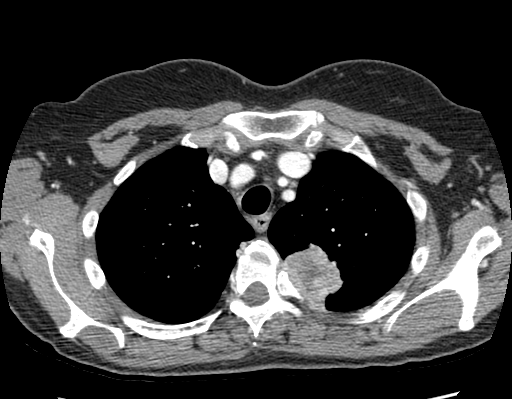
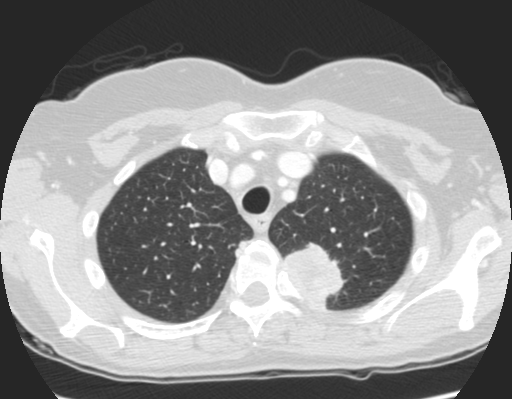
CT of the chest, axial slice, mediastinal window, then lung window.
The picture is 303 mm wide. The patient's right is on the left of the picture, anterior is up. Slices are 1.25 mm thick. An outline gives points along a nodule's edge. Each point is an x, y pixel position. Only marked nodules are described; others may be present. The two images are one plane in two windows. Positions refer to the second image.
A solid mass is seen in the left upper lung, posteriorly; it measures about 40 x 32 mm on this slice. It is dense throughout, with no ground-glass part. It is of soft-tissue attenuation, about 90 HU. Its edge follows 311,242 303,249 289,253 285,257 286,267 302,296 314,305 326,308 325,299 327,296 336,293 343,285 342,274 336,260 331,261 321,247.